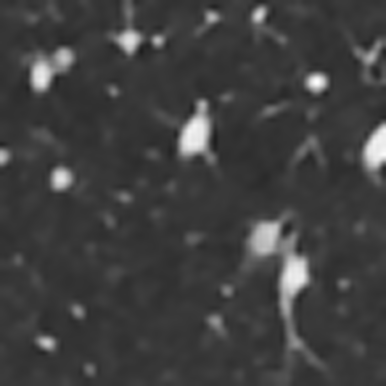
CT of the chest, four magnified axial slices from top to bottom, lung window.
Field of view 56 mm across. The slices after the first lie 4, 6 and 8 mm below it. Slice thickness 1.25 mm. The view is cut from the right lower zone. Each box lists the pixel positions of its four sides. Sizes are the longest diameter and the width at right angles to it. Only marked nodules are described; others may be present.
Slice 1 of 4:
This slice shows a solid pulmonary nodule of about 0.6 x 0.4 cm in the right lower zone. Its bounding box is left=249, top=222, right=284, bottom=258.
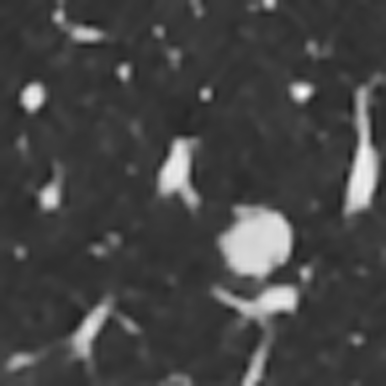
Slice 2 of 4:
There is a solid pulmonary nodule in the right lower lung, surrounded by aerated lung, measuring about 1.2 x 1.1 cm. It is dense throughout, with no ground-glass part. It lies within left=217, top=206, right=295, bottom=279.
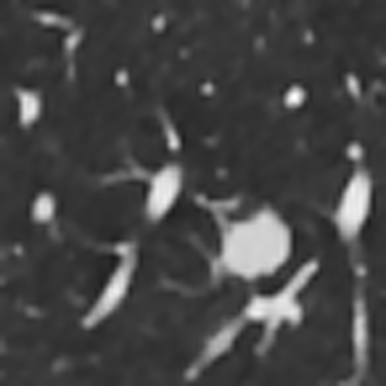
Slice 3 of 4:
Solid pulmonary nodule in the lower zone of the right lung, away from the chest wall, about 1.2 x 0.9 cm. Location on the image: left=222, top=207, right=295, bottom=279.
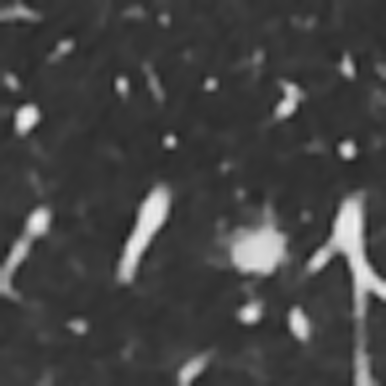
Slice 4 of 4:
Solid pulmonary nodule in the right lower lung, about 0.9 x 0.8 cm. It lies within left=233, top=222, right=290, bottom=279.
Impression: Solid pulmonary nodule in the right lower lung, up to 1.2 cm on these images.